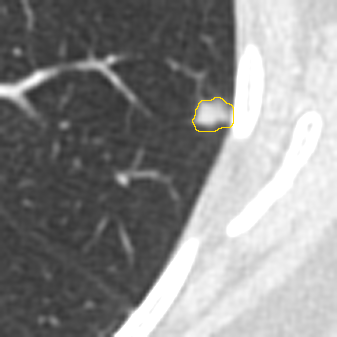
CT of the chest, transverse slice, magnified, lung window (level -550, width 1400 HU).
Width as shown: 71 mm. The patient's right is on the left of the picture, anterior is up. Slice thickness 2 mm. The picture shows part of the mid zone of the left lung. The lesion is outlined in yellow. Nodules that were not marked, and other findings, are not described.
There is a solid lung nodule in the left mid lung, abutting the pleura, measuring about 0.8 x 0.7 cm.